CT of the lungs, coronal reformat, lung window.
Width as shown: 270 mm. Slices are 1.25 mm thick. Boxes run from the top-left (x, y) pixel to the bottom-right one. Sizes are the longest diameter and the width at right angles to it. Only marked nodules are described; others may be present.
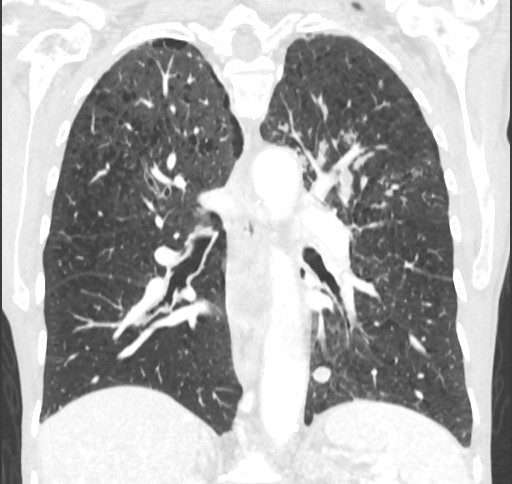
FINDINGS: A solid nodule is seen in the basal zone of the left lung; it measures about 10 by 8 mm on this plane. It is of uniform soft-tissue density and hides the vessels within it. It lies within (314, 366) to (330, 381).
IMPRESSION: Left basal zone: solid nodule, 10 mm.